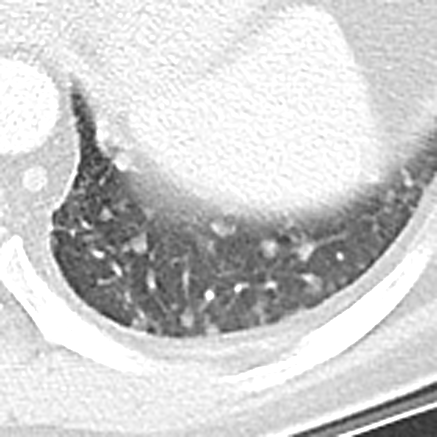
Thoracic CT, transverse slice, magnified, lung window.
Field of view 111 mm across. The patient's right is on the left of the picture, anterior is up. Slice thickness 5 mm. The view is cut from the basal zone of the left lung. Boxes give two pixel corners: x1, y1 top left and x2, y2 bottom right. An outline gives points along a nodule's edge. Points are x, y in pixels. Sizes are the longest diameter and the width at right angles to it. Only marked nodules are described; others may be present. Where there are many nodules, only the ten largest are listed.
On this image: At least 11 nodules are seen on this slice. (1) 1.3 x 0.6 cm cluster of touching nodules or irregular nodule in the left lung, outline 101,130 97,142 110,152 117,168 128,173 134,158 125,152 114,152 108,143 109,133. (2) Pulmonary nodule, 0.7 x 0.5 cm, in the left lung, outline 143,232 130,238 125,236 135,251 148,247 148,236. (3) Pulmonary nodule, 0.6 x 0.5 cm, in the left lung, abutting the pleura, outline 130,322 130,330 140,334 148,333 153,327 144,315. (4) 0.5 x 0.4 cm pulmonary nodule in the left lung, subpleural, within x1=180 y1=310 x2=197 y2=325. (5) Pulmonary nodule, 0.5 x 0.4 cm, in the left lung, against the costal pleura, outline 202,327 207,334 220,333 220,327 212,322. (6) Pulmonary nodule, 0.7 x 0.5 cm, in the left lung, outline 211,224 209,231 224,240 231,239 236,228 218,221. (7) 0.7 x 0.3 cm pulmonary nodule in the left lung, outline 267,302 258,302 246,318 267,311. (8) Pulmonary nodule, 0.5 x 0.4 cm, in the left basal lung, within x1=263 y1=239 x2=278 y2=259. (9) 0.6 x 0.4 cm pulmonary nodule in the left basal lung, within x1=299 y1=241 x2=314 y2=262. (10) 0.6 x 0.5 cm pulmonary nodule in the basal zone of the left lung, within x1=304 y1=269 x2=325 y2=292.
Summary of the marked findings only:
Multiple pulmonary nodules, up to 1.3 cm here.